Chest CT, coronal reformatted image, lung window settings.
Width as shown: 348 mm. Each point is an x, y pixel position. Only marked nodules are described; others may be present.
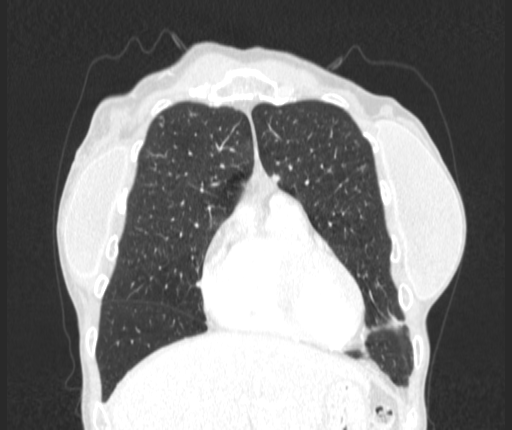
Description: Solid nodule in the left lung, about 0.6 x 0.6 cm. It is dense throughout, with no ground-glass part. It lies at (276, 178).